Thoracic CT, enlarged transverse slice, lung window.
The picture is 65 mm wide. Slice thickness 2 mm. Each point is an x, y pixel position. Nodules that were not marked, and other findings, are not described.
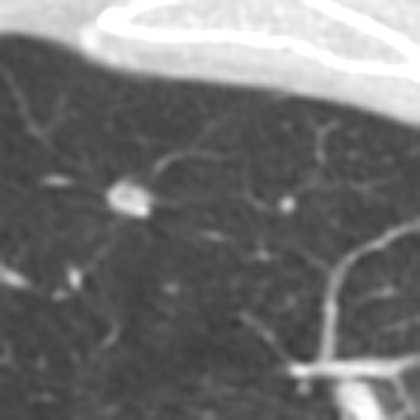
- Findings: Nodule in the lung, surrounded by aerated lung, about 0.8 x 0.6 cm.
- Position: (136, 201).
- Impression: 0.8 cm nodule in the lung.